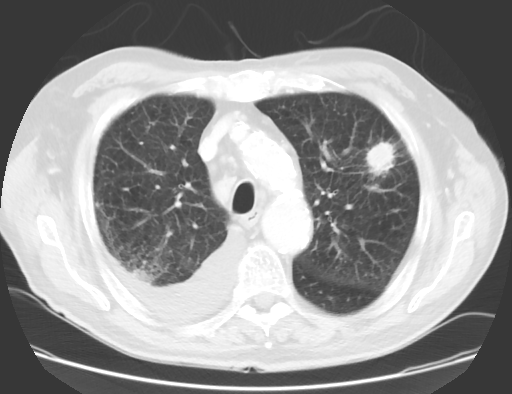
CT of the chest with intravenous contrast, axial image, lung window.
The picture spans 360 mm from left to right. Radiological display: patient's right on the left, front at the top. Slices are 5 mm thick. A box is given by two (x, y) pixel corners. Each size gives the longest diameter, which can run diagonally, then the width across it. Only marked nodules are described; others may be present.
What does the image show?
This slice shows a solid mass of about 26 by 21 mm in the left upper lobe.
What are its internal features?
It is dense throughout, with no ground-glass part.
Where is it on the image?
Its bounding box is (365, 142)-(395, 178).